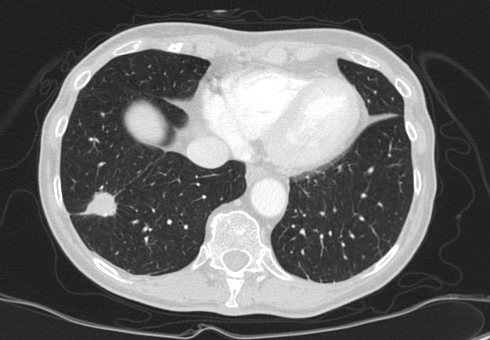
Chest CT, whole-chest slice followed by magnified views.
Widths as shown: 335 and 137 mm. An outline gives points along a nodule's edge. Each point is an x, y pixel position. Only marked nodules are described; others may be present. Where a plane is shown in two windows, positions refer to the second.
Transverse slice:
There is a solid nodule in the right basal lung, close to the pleura, measuring about 26 x 19 mm. Its edge follows 81,214 96,213 101,216 106,216 108,214 113,215 116,211 116,204 113,201 113,196 111,196 108,193 96,193 93,201.
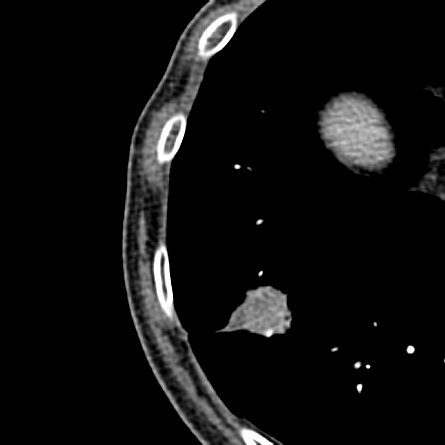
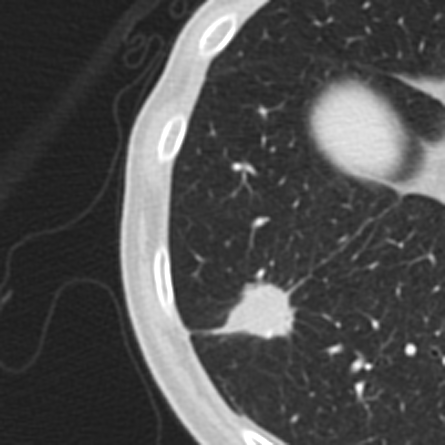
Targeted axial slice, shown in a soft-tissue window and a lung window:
The nodule measures about 26 x 19 mm here. It is of soft-tissue attenuation, about 30 HU. Its edge follows 216,333 248,331 260,338 270,338 275,334 287,335 293,326 293,310 287,304 287,293 275,286 248,286 241,304.
Conclusion: Solid nodule in the right basal zone, up to 26 mm on these images.